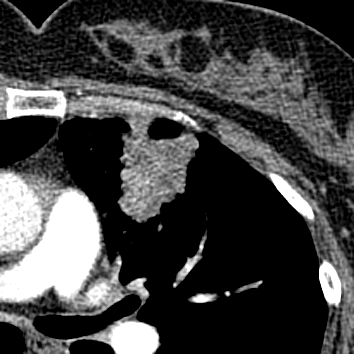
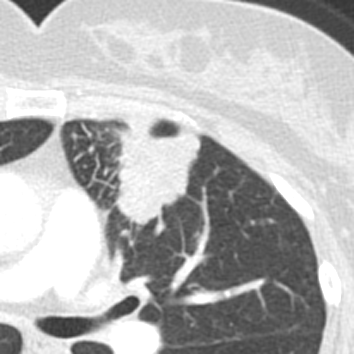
Chest CT, transverse slice, magnified, mediastinal window, then lung window.
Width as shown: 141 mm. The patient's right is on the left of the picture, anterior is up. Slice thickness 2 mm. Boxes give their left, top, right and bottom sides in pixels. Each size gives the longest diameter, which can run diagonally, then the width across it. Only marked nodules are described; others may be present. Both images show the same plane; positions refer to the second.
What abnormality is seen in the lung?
A solid mass is seen in the lung; it measures about 42 by 32 mm on this slice.
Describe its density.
On the soft-tissue window it remains visible, about 40 HU.
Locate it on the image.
Position: left=119, top=131, right=198, bottom=224.